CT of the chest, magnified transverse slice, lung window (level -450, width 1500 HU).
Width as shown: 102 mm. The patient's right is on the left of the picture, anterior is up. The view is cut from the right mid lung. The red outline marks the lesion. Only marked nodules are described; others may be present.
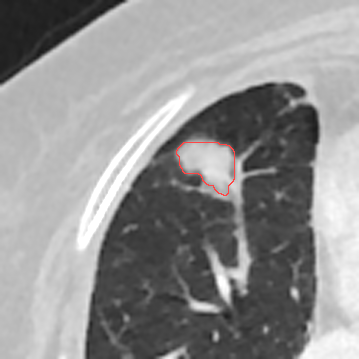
FINDINGS: A solid nodule is seen in the mid zone of the right lung, subpleural; it measures about 18 x 14 mm on this slice. It is of uniform soft-tissue density and hides the vessels within it.